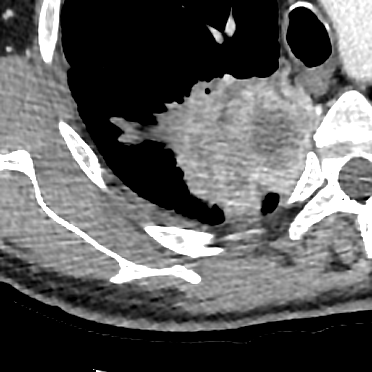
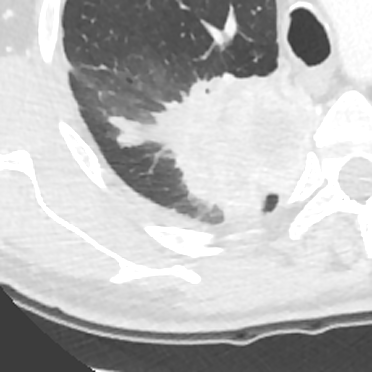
Thoracic CT, axial slice, magnified, mediastinal window, then lung window.
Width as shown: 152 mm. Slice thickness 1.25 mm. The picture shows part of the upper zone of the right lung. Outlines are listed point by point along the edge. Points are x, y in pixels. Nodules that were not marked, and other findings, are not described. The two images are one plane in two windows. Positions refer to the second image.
FINDINGS: Solid mass in the right upper zone, about 81 x 60 mm. On the soft-tissue window it remains visible, about 80 HU. Its edge follows 314,105 280,63 265,78 196,86 151,126 119,123 120,143 156,143 186,185 223,214 249,219 287,193.
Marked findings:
81 mm solid mass in the right upper lung.